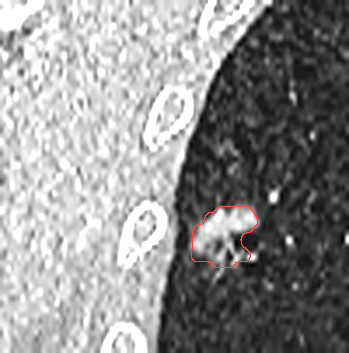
CT of the lungs, targeted coronal reformat, lung window (level -450, width 1500 HU).
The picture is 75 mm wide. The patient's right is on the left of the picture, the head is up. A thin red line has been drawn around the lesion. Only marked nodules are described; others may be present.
{"findings": "There is a nodule in the lung, measuring about 16 by 13 mm.", "impression": "16 mm nodule in the lung."}